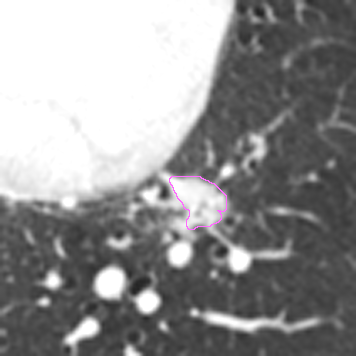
Thoracic CT, magnified axial image, lung window (level -550, width 1400 HU).
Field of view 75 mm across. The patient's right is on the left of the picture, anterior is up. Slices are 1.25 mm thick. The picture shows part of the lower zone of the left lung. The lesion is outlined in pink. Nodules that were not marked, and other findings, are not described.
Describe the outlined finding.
A solid nodule is seen in the lower zone of the left lung; it measures about 1.3 x 1.0 cm on this slice.